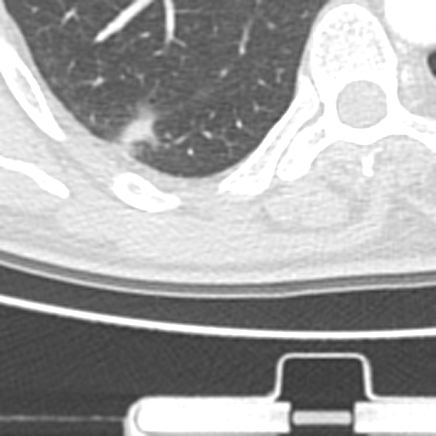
Thoracic CT, seven magnified axial slices from top to bottom, lung window.
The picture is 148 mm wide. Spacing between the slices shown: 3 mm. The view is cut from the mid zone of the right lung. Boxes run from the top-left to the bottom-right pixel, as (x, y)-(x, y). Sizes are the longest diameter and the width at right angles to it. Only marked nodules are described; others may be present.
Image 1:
There is a solid pulmonary nodule in the mid zone of the right lung, measuring about 14 by 9 mm. This slice passes near its upper edge. Its bounding box is (122, 118)-(155, 145).
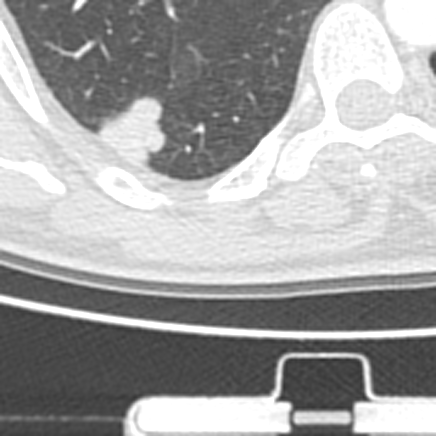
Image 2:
This slice shows a solid pulmonary nodule of about 24 by 20 mm in the right mid zone, abutting the pleura. Position: (100, 100)-(165, 165).
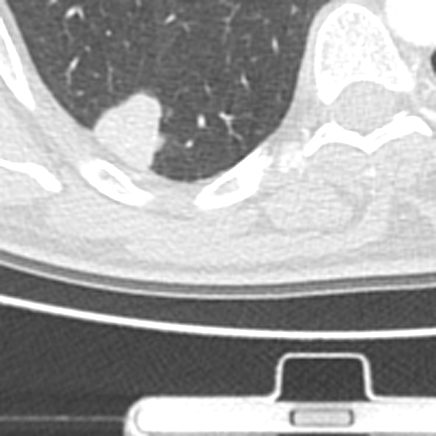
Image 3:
A solid pulmonary nodule is seen in the right mid lung, against the costal pleura; it measures about 26 by 24 mm on this slice. Location on the image: (93, 95)-(162, 170).
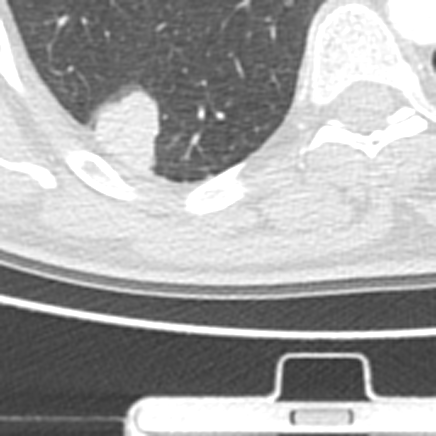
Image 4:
A solid pulmonary nodule is seen in the right mid zone, abutting the pleura; it measures about 28 by 23 mm on this slice. It is dense throughout, with no ground-glass part. It lies within (95, 93)-(160, 174).
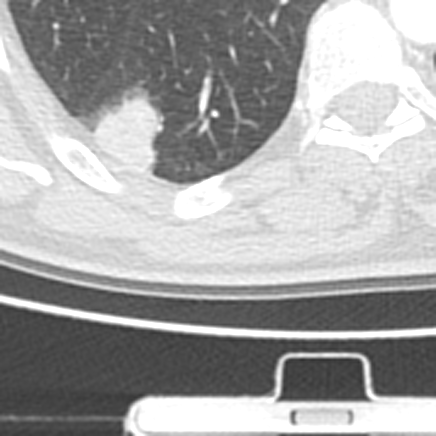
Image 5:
This slice shows a solid pulmonary nodule of about 30 by 26 mm in the mid zone of the right lung, abutting the pleura. It lies within (88, 88)-(165, 172).
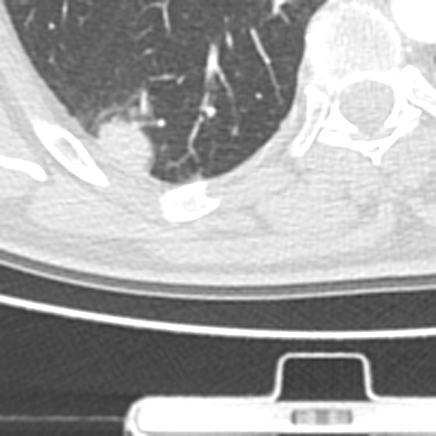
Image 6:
Solid pulmonary nodule in the mid zone of the right lung, about 24 by 15 mm. Its bounding box is (97, 117)-(157, 174).
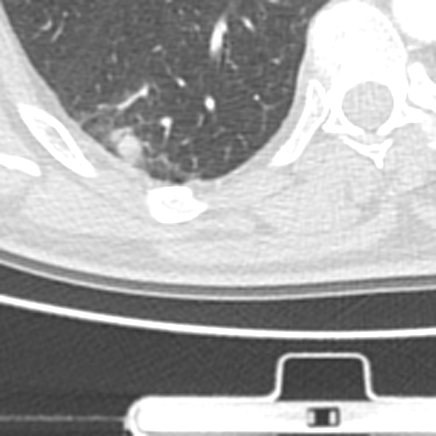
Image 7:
Solid pulmonary nodule in the right mid lung, about 13 by 10 mm. It is larger on the slices above. Location on the image: (110, 128)-(143, 162).
Summary: Solid pulmonary nodule in the right mid zone. It has a volume of about 6.2 mL and a craniocaudal extent of 22 mm.